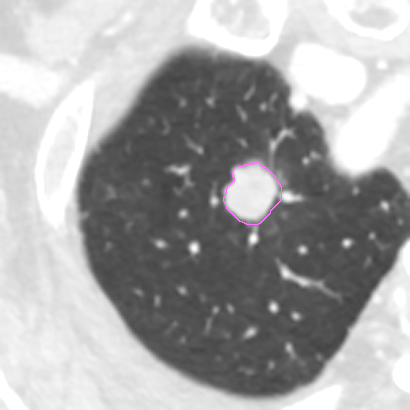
CT of the chest, enlarged axial slice, lung window.
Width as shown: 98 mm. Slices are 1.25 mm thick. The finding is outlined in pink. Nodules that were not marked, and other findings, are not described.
Findings: This slice shows a solid nodule of about 1.4 x 1.3 cm in the lung.